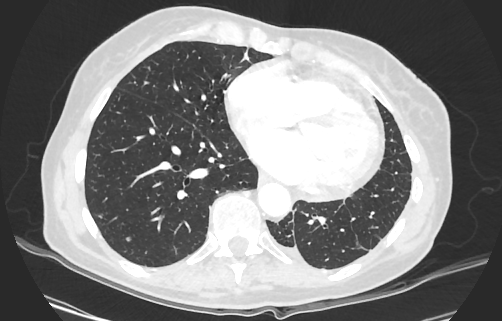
CT of the chest, series of six axial images, cranial to caudal, lung window settings.
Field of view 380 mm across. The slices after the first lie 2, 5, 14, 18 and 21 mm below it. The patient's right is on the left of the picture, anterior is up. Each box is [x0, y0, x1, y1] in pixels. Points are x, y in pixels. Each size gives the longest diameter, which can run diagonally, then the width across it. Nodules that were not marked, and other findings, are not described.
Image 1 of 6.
Lung nodule in the lower zone of the right lung, posteriorly, about 0.5 x 0.4 cm. Location on the image: (129, 239).
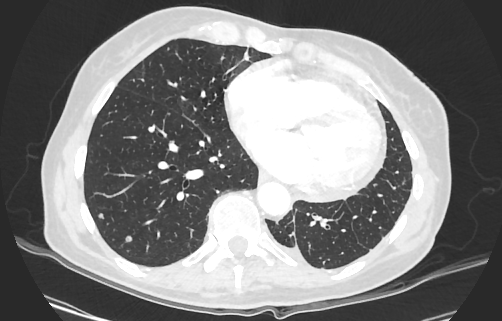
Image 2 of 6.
Three nodules are seen on this slice. (1) Lung nodule, 0.5 x 0.4 cm, in the right lower zone, posteriorly, close to the pleura, within [98, 213, 104, 218]. (2) Lung nodule, 0.6 x 0.6 cm, in the lower zone of the right lung, posterior, within [125, 236, 132, 242]. (3) Lung nodule, 0.3 x 0.3 cm, in the lower zone of the left lung, posterior, subpleural, at (320, 258).
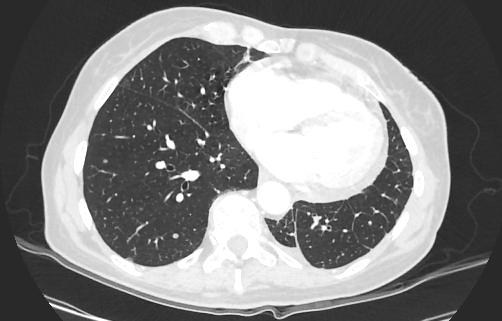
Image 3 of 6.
Three nodules are seen on this slice. (1) Lung nodule, 0.4 x 0.3 cm, in the lower zone of the right lung, at (105, 161). (2) Lung nodule, 0.3 x 0.3 cm, in the lower zone of the right lung, posteriorly, at (141, 209). (3) 0.5 x 0.4 cm lung nodule in the lower zone of the right lung, posteriorly, surrounded by aerated lung, at (176, 235).
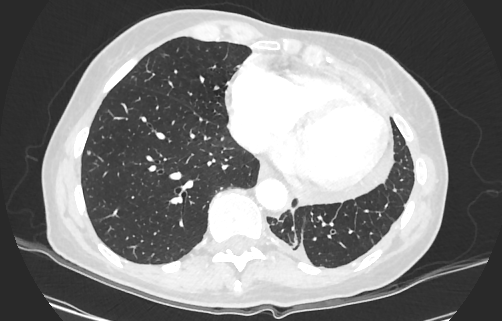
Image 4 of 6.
This slice shows a lung nodule of about 0.5 x 0.4 cm in the right lower lung, close to the pleura. It lies about 2 mm from the chest wall pleura. It lies at (89, 153).
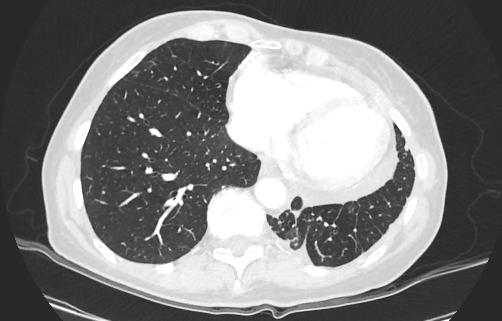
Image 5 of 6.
Three nodules are seen on this slice. (1) Lung nodule, 0.3 x 0.3 cm, in the right lower lung, at (103, 193). (2) 0.5 x 0.4 cm lung nodule in the right lower lung, away from the chest wall, at (150, 190). (3) 0.5 x 0.3 cm lung nodule in the left lower zone, at (406, 147).
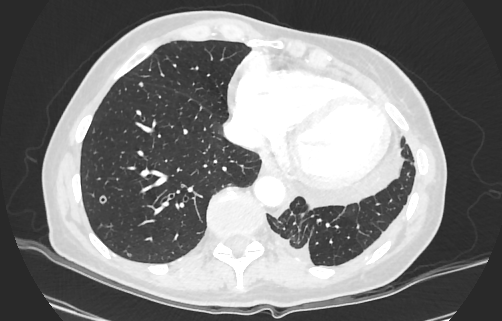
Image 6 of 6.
There are three pulmonary nodules on this slice. (1) 0.8 x 0.6 cm lung nodule in the right lower lung, within [99, 195, 107, 205]. (2) 0.5 x 0.3 cm lung nodule in the right lower zone, posterior, at (128, 254). (3) Lung nodule, 0.4 x 0.3 cm, in the right lower zone, anteriorly, at (142, 84).
IMPRESSION: These slices show multiple nodules in both lungs.